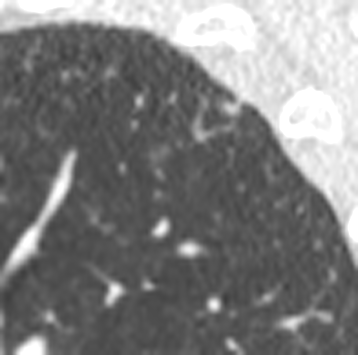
Chest CT, enlarged sagittal reformatted image, lung window (level -600, width 1500 HU).
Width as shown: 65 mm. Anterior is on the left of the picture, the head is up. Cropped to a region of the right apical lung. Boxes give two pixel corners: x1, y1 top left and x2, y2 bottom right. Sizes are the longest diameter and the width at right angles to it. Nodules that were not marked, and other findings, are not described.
FINDINGS: Pulmonary nodule in the right apical zone, about 0.3 x 0.2 cm. It lies within x1=224 y1=104 x2=240 y2=113.